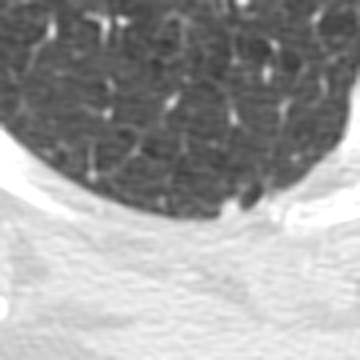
Thoracic CT, five magnified axial slices from top to bottom, lung window settings.
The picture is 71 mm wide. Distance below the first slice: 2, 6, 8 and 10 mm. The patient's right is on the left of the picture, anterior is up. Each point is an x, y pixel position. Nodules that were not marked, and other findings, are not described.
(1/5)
There is a solid nodule in the lung, measuring about 6 by 4 mm. This slice passes near its upper edge. Position: (233, 207).
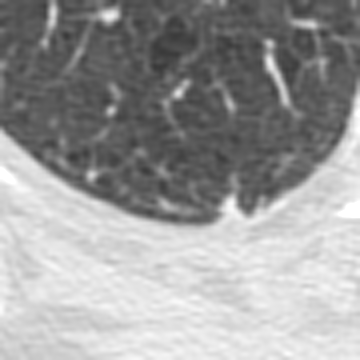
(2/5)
A solid nodule is seen in the lung; it measures about 7 by 4 mm on this slice. It is larger on the slices below. Position: (231, 213).
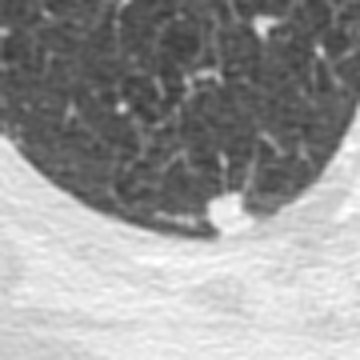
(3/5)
There are two pulmonary nodules on this slice. (1) Nodule, 4 by 2 mm, at (191, 224). (2) 10 by 8 mm solid nodule, at (228, 215).
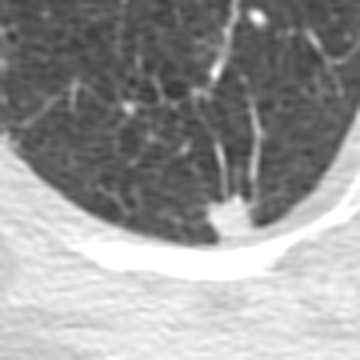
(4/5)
Solid nodule in the lung, in contact with the chest wall pleura, about 10 by 10 mm.
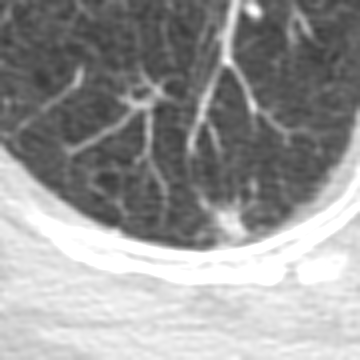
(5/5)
Solid nodule in the lung, about 10 by 8 mm. Location on the image: (228, 220).
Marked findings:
These slices show two nodules.